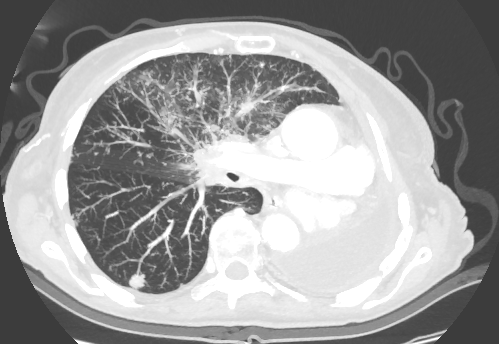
Chest CT, axial maximum intensity projection, 9 mm slab, lung window (level -600, width 1600 HU).
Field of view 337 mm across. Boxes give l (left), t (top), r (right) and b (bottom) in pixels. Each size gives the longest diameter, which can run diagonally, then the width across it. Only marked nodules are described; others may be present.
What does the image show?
This projection shows a solid nodule of about 12 x 11 mm in the right lung, posteriorly.
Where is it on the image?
It lies within l=129, t=274, r=145, b=288.